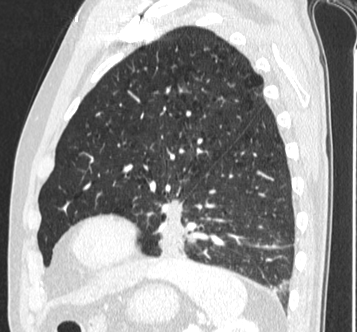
Chest CT, sagittal reconstruction, lung window settings.
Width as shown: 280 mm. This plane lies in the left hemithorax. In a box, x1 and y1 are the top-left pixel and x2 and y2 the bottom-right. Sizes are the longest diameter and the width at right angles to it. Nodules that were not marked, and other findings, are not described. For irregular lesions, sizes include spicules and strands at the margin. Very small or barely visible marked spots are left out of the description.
Solid mass in the left lower zone, about 32 x 22 mm. It is dense throughout, with no ground-glass part. Its bounding box is x1=160 y1=225 x2=199 y2=251.